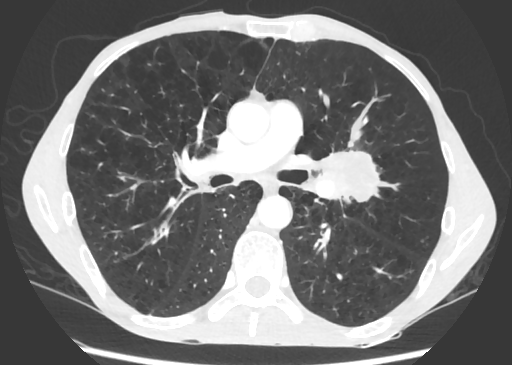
Thoracic CT, an overview slice, then enlarged views.
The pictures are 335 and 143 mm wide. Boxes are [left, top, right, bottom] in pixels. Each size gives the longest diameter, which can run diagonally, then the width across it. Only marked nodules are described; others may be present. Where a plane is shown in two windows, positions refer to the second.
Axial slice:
This slice shows a lobulated or irregular solid mass of about 5.5 x 3.4 cm in the left mid zone. It lies within [302, 151, 386, 203].
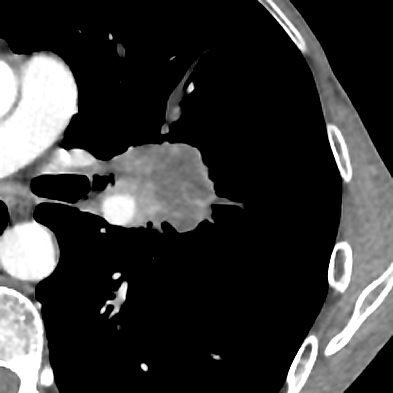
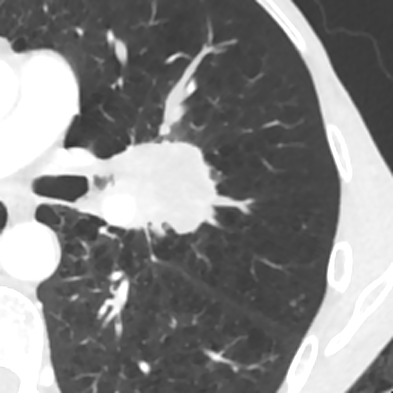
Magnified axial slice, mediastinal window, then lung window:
This slice shows a solid mass of about 5.5 x 3.4 cm in the lung. On the soft-tissue window it remains visible, about 50 HU. It lies within [78, 142, 229, 236].
Impression: Solid mass in the mid zone of the left lung, up to 5.5 cm on these images.